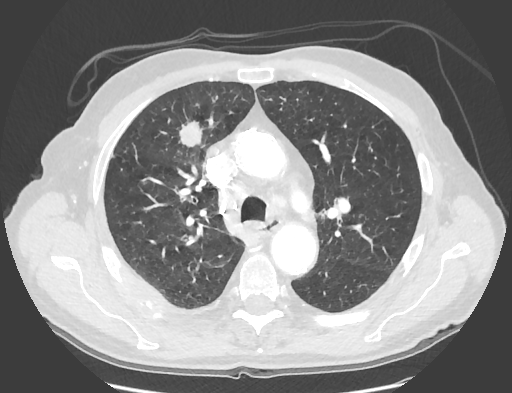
Thoracic CT with intravenous contrast, five axial slices from top to bottom, lung window settings.
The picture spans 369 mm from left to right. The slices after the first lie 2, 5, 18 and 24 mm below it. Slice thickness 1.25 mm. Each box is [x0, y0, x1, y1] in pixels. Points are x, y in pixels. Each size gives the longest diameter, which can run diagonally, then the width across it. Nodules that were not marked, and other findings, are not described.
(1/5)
There is a solid lung nodule in the right upper zone, anteriorly, measuring about 2.0 x 1.6 cm. Location on the image: [180, 122, 201, 148].
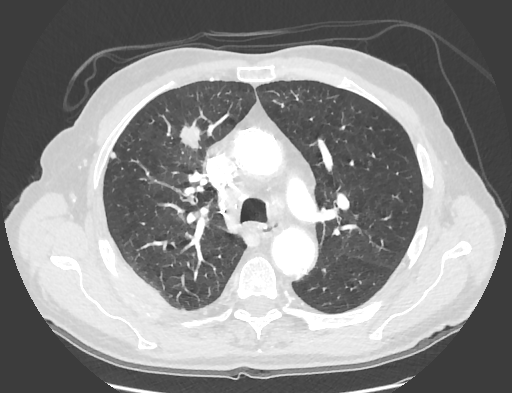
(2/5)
Two nodules are seen on this slice. (1) Lung nodule, 0.6 x 0.4 cm, in the right upper lung, abutting the pleura, at (113, 155). (2) 1.8 x 1.5 cm solid lung nodule in the right upper lung, anteriorly, within [181, 127, 200, 149].
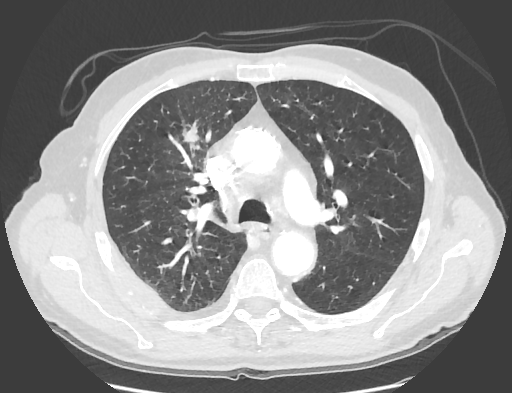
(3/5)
This slice shows a solid lung nodule of about 1.3 x 0.8 cm in the upper zone of the right lung, anterior. It lies within [185, 126, 197, 141].
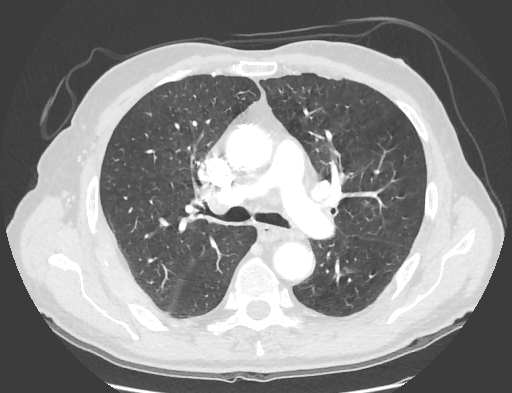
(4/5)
No nodule is marked on this slice.
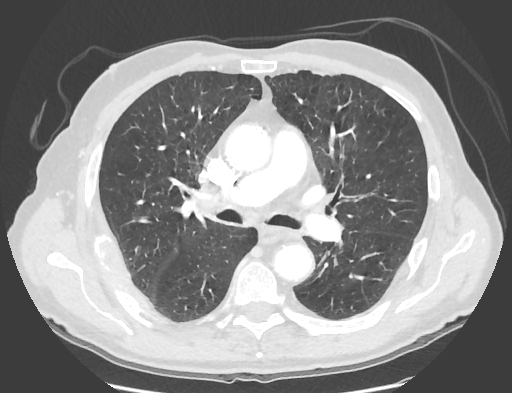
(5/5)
No nodule is recorded at this level.
Conclusion: These slices show two nodules in the right lung.